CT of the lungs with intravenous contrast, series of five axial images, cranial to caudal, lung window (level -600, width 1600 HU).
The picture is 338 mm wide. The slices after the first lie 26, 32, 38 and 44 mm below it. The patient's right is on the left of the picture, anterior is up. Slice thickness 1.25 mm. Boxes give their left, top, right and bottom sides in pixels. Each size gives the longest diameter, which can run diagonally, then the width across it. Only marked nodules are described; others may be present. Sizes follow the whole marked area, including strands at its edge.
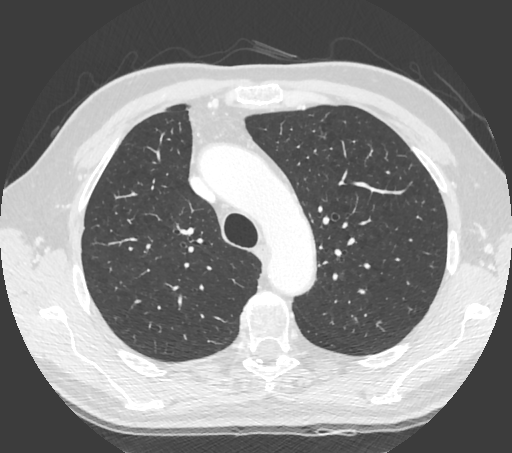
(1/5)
No marked nodule on this slice.
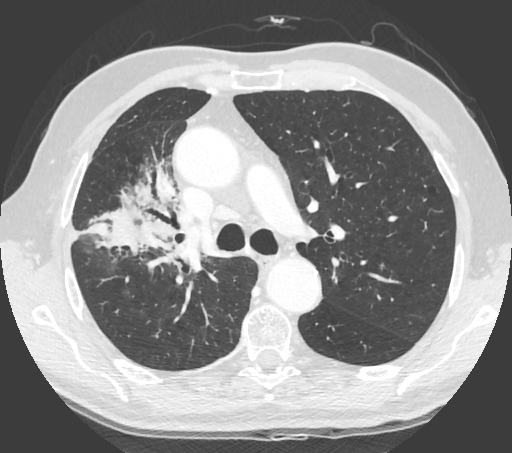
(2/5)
A solid mass is seen in the mid zone of the right lung; it measures about 7.8 x 5.6 cm on this slice. Its bounding box is left=72, top=163, right=175, bottom=254.
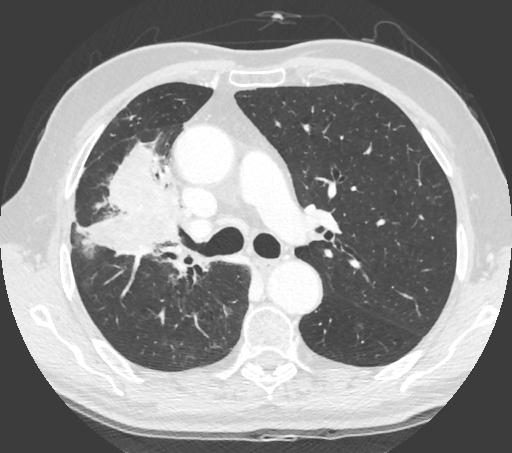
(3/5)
There is a solid mass in the right mid lung, against the mediastinum or hilum, measuring about 7.6 x 6.4 cm. Its bounding box is left=76, top=143, right=180, bottom=252.
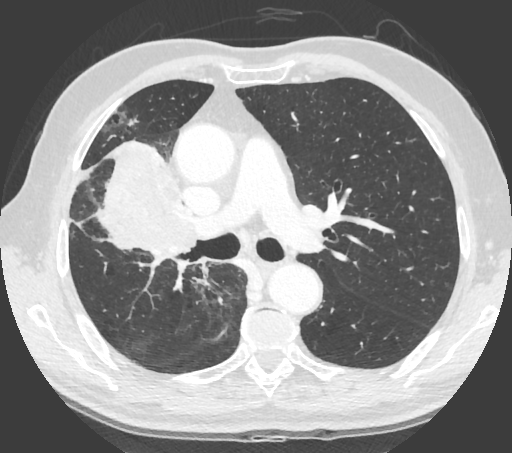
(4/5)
There is a solid mass in the right mid lung, abutting the mediastinal or hilar structures, measuring about 8.4 x 6.4 cm. It lies within left=97, top=142, right=197, bottom=259.
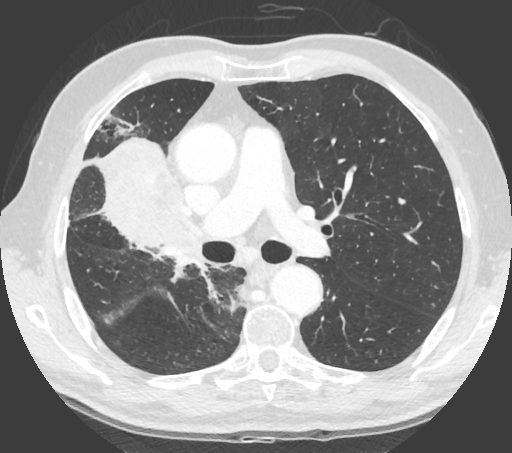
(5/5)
This slice shows a lobulated or irregular solid mass of about 10.9 x 6.2 cm in the right mid zone, abutting the mediastinal or hilar structures. It is of uniform soft-tissue density and hides the vessels within it. Position: left=81, top=136, right=207, bottom=281.
IMPRESSION: Solid mass in the right mid lung, up to 10.9 cm on these images.